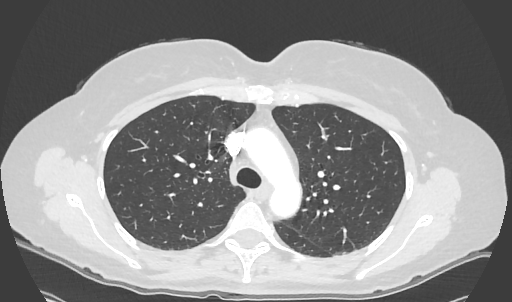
Thoracic CT, contrast-enhanced, seven axial slices from top to bottom, lung window.
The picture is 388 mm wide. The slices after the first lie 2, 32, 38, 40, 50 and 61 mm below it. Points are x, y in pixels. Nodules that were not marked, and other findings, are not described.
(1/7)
No nodule is recorded at this level.
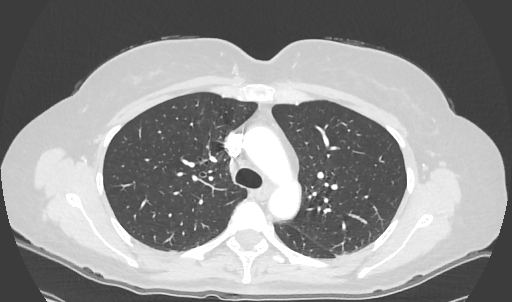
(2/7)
No nodule is recorded at this level.
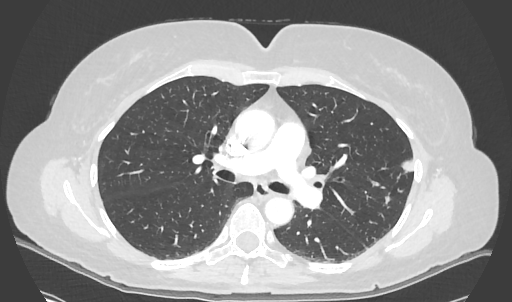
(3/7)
This slice shows two pulmonary nodules. (1) Nodule, 0.6 x 0.5 cm, in the mid zone of the left lung, at (388, 199). (2) Solid nodule, 1.2 x 1.1 cm, in the left mid lung, abutting the pleura, at (407, 166).
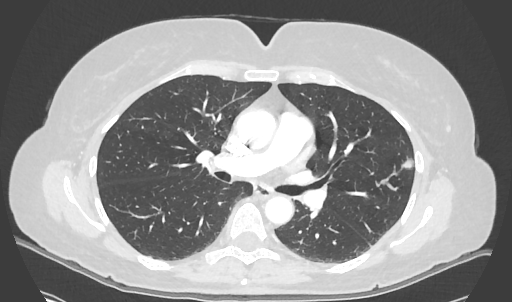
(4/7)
Ovoid solid nodule in the mid zone of the left lung, in contact with the chest wall pleura, about 1.2 x 0.8 cm. It lies at (409, 164).
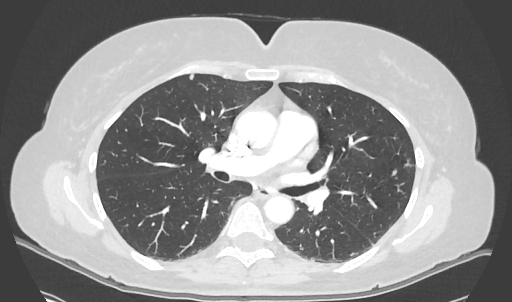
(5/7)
Solid nodule in the left mid zone, about 0.7 x 0.4 cm. This slice passes near its lower edge. Location on the image: (408, 164).
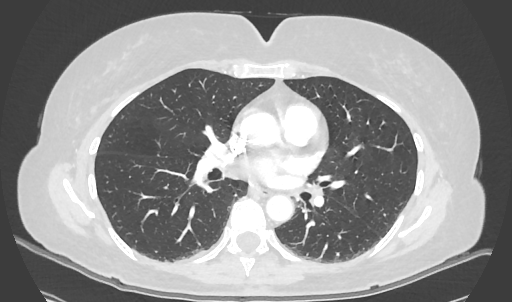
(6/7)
No marked nodule on this slice.
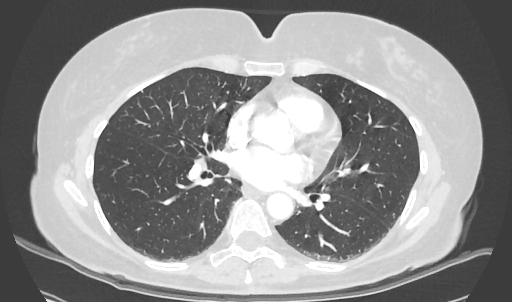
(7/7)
No nodule is marked on this slice.
Impression: These slices show two nodules in the left lung.